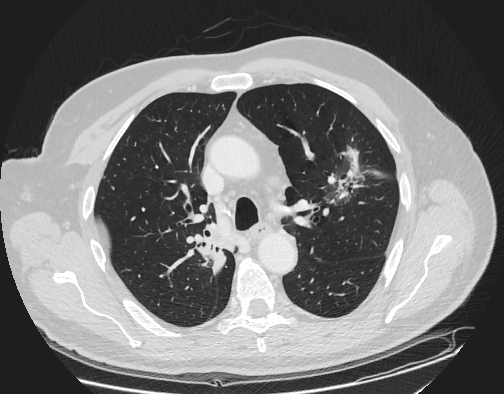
Thoracic CT, series of seven axial images, cranial to caudal, lung window (level -450, width 1500 HU).
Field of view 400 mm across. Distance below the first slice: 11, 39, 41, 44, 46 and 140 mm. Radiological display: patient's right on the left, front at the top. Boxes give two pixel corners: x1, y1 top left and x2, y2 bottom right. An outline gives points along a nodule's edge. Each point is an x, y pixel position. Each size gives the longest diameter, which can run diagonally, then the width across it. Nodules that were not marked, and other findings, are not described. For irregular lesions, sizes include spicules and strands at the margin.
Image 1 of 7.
There is a cluster of touching nodules or irregular nodule in the right upper lobe, measuring about 19 by 14 mm. Position: x1=210 y1=251 x2=225 y2=273.
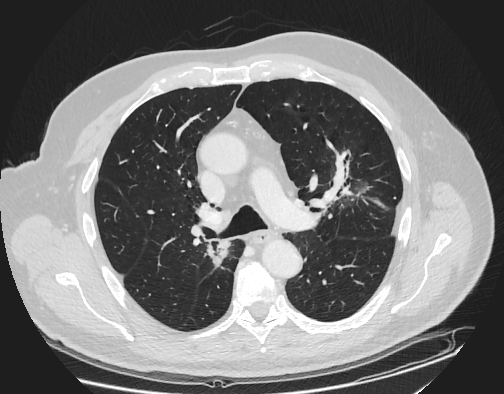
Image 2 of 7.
At least two nodules are seen on this slice. (1) 18 by 7 mm irregular nodule or cluster of touching nodules in the right upper lobe, outline 209,245 208,246 209,254 213,258 214,263 218,266 220,264 220,259 219,257 212,254 214,252 212,250 211,245. (2) 14 by 9 mm cluster of touching nodules or irregular nodule in the right upper lobe, within x1=218 y1=241 x2=229 y2=258.
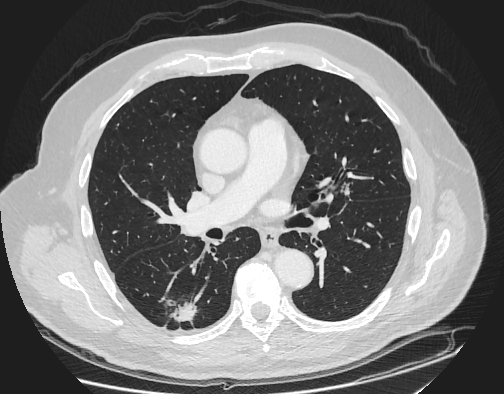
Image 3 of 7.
There is a solid nodule in the right mid lung, posteriorly, measuring about 20 by 14 mm. Location on the image: x1=173 y1=303 x2=197 y2=321.
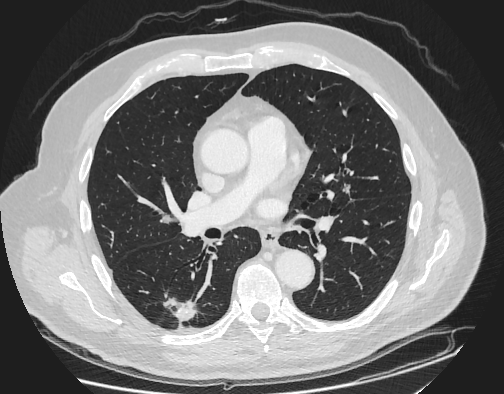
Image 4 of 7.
A cluster of touching nodules or irregular nodule is seen in the right mid zone, posteriorly; it measures about 28 by 20 mm on this slice. It is dense throughout, with no ground-glass part. Location on the image: x1=163 y1=299 x2=197 y2=322.
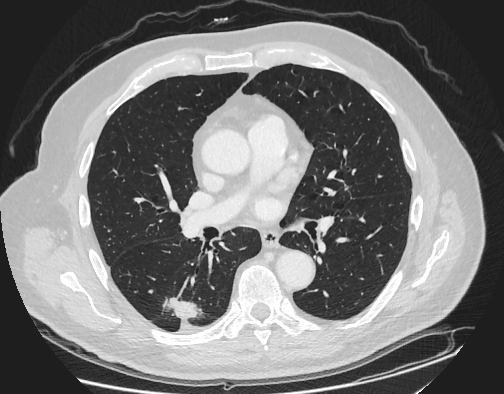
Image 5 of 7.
There is a solid nodule in the mid zone of the right lung, posteriorly, measuring about 25 by 18 mm. Its bounding box is x1=168 y1=298 x2=197 y2=321.
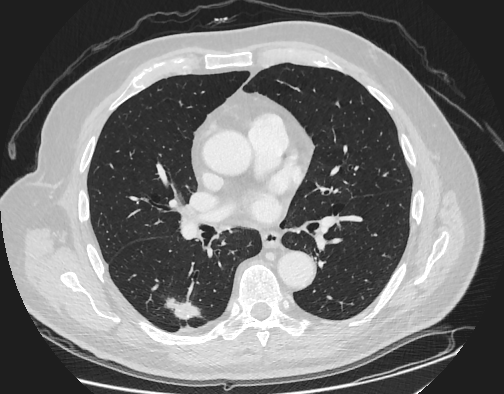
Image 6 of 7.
This slice shows an irregular solid nodule of about 27 by 15 mm in the right mid lung, posteriorly. Position: x1=167 y1=299 x2=199 y2=319.
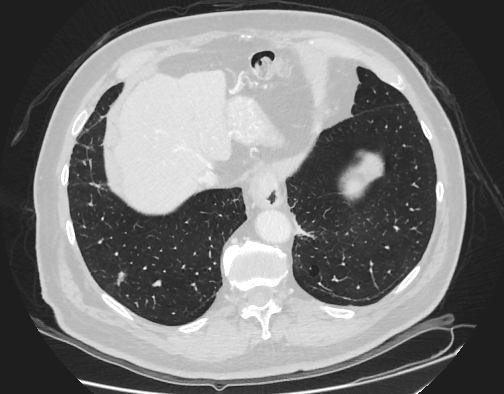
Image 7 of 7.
There is a solid nodule in the right lower lobe, posteriorly, subpleural, measuring about 14 by 6 mm. It lies within x1=118 y1=271 x2=124 y2=287.
Conclusion: These slices show multiple nodules in the right lung.